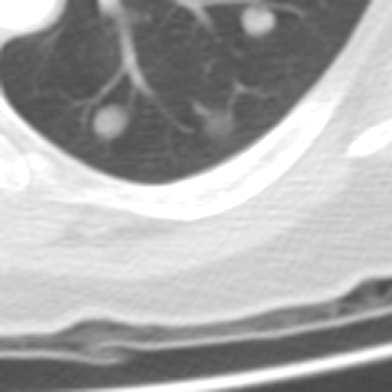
Chest CT, magnified transverse slice, lung window.
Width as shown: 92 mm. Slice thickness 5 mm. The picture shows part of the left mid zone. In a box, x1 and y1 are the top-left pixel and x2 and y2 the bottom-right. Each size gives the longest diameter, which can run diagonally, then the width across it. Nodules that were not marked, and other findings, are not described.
This slice shows three pulmonary nodules. (1) 9 mm pulmonary nodule in the left lung, peripheral, within x1=96 y1=105 x2=124 y2=141. (2) Solid pulmonary nodule, 8 mm, in the left mid zone, within x1=204 y1=109 x2=233 y2=137. (3) Pulmonary nodule, 9 x 7 mm, in the left lung, surrounded by aerated lung, within x1=244 y1=8 x2=279 y2=39.